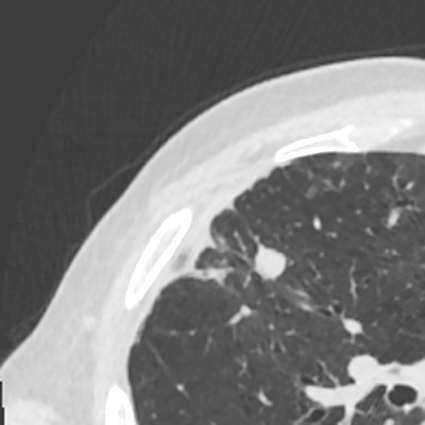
Chest CT, five magnified axial slices from top to bottom, lung window settings.
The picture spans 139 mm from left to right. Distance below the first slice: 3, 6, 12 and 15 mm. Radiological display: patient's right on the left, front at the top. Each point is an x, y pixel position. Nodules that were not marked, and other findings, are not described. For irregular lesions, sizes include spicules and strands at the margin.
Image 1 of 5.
This slice shows two pulmonary nodules. (1) Solid nodule, 18 by 15 mm, at (220, 275). (2) Solid nodule, 12 by 12 mm, at (269, 264).
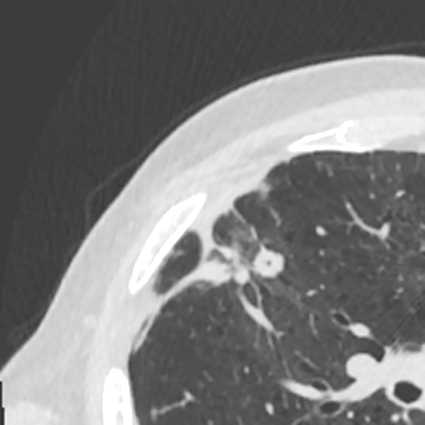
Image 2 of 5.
There is a solid mass in the lung, measuring about 33 by 27 mm.
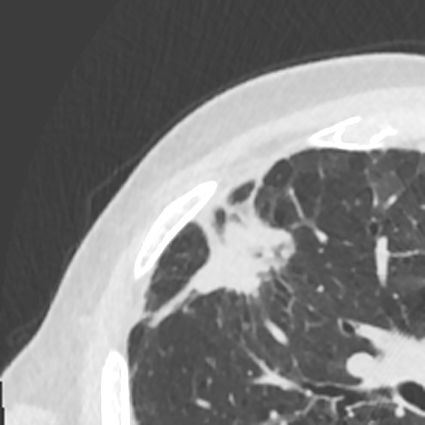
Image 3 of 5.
There is an irregular solid mass in the lung, measuring about 42 by 30 mm.
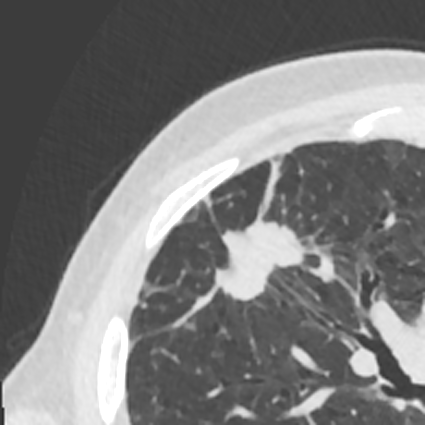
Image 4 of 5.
There is a solid mass in the lung, measuring about 32 by 23 mm.
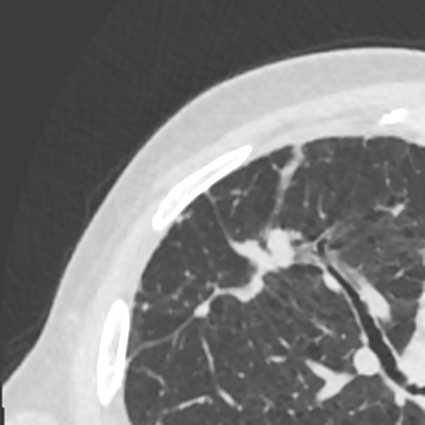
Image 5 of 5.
A solid mass is seen in the lung; it measures about 31 by 18 mm on this slice.
Impression: These slices show multiple lesions.